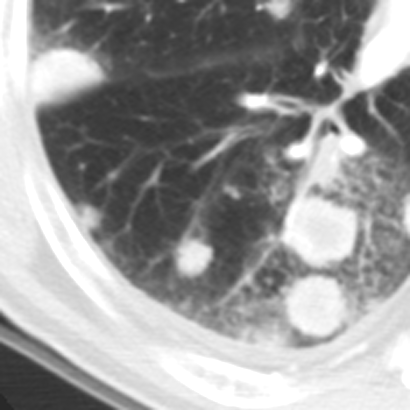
CT of the lungs, targeted axial slice, lung window.
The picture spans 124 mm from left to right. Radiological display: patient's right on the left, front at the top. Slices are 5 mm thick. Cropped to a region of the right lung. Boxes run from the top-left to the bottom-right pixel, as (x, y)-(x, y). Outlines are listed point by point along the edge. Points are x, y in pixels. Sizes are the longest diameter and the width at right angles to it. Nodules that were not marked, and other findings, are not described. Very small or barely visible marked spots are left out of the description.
Findings: This slice shows at least six nodules. (1) Nodule, 23 x 16 mm, in the right lung, against the costal pleura, outline (101, 65) (75, 47) (50, 49) (33, 63) (30, 84) (35, 103) (44, 104) (52, 97) (99, 85) (104, 79). (2) 7 mm nodule in the right lung, in contact with the chest wall pleura, outline (86, 207) (79, 211) (79, 217) (92, 227) (101, 215). (3) 12 x 11 mm nodule in the right lung, close to the pleura, outline (182, 245) (179, 267) (185, 276) (197, 279) (213, 262) (213, 250) (208, 245). (4) Solid nodule, 21 x 19 mm, in the right lung, within (287, 272)-(344, 337). (5) 23 x 22 mm solid nodule in the right lung, within (287, 203)-(358, 269). (6) 18 x 12 mm nodule in the right lung, surrounded by aerated lung, outline (336, 135) (322, 142) (308, 177) (309, 188) (331, 192) (343, 188) (346, 182) (346, 152) (343, 142).
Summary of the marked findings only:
Multiple pulmonary nodules, up to 23 mm here.